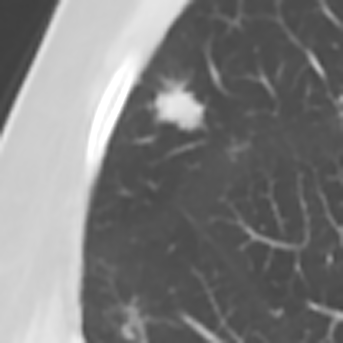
Thoracic CT, axial image, magnified, lung window.
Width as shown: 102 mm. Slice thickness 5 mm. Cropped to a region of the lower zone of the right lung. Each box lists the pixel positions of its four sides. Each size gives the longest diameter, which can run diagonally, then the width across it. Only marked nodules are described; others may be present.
FINDINGS: Pulmonary nodule in the right lower lung, peripheral, about 18 by 16 mm. Location on the image: left=152, top=82, right=210, bottom=137.